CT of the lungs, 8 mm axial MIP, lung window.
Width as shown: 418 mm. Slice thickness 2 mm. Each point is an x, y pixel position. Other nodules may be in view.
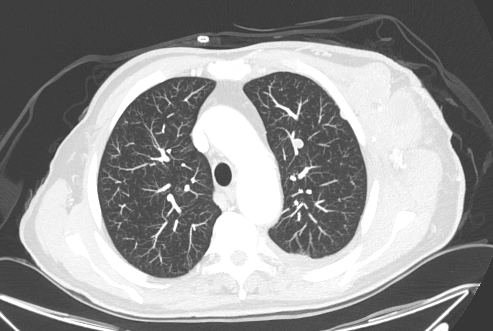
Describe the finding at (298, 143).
Solid nodule in the left upper lung, about 9 mm.